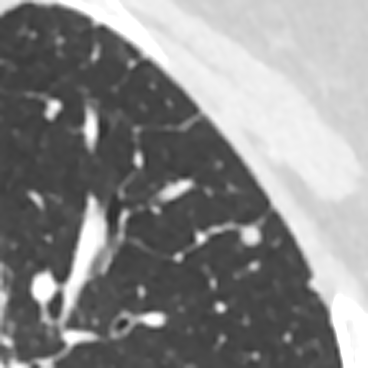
CT of the chest, axial slice, magnified, lung window settings.
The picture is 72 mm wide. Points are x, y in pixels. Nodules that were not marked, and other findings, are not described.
Nodule in the lung, close to the pleura, about 5 mm. It lies at (252, 237).